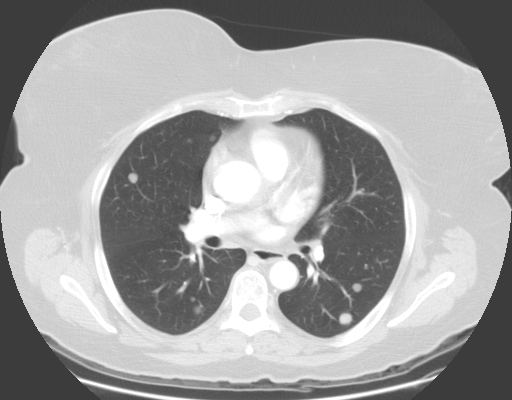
Chest CT, whole-chest slice followed by magnified views.
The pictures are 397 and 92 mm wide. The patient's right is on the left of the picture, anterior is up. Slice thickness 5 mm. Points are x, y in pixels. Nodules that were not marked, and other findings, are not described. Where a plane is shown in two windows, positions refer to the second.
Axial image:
This slice shows seven pulmonary nodules. (1) Nodule, 8 mm, in the right mid lung, at (134, 178). (2) 5 mm nodule in the mid zone of the right lung, anterior, at (190, 140). (3) 4 mm nodule in the right mid zone, posterior, away from the chest wall, at (192, 298). (4) 8 mm nodule in the mid zone of the right lung, posteriorly, at (198, 309). (5) 8 x 6 mm nodule in the right mid zone, anterior, against the mediastinum or hilum, at (213, 138). (6) 12 x 10 mm solid nodule in the left mid lung, posterior, close to the pleura, at (346, 319). (7) 9 x 7 mm nodule in the left mid lung, posterior, away from the chest wall, at (356, 288).
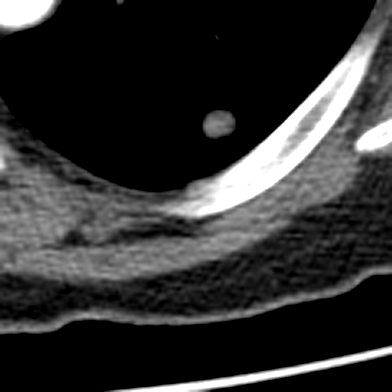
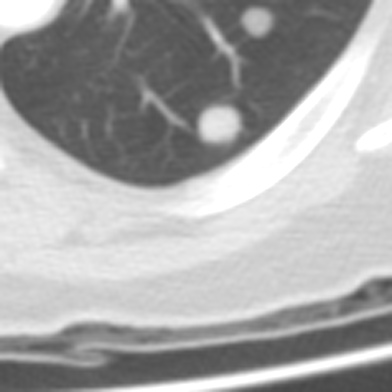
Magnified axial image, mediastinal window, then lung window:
There are two pulmonary nodules on this slice. (1) Solid nodule, 12 x 10 mm, subpleural, at (221, 124). (2) Nodule, 9 x 7 mm, away from the chest wall, at (255, 23).
Summary: These slices show multiple nodules in both lungs.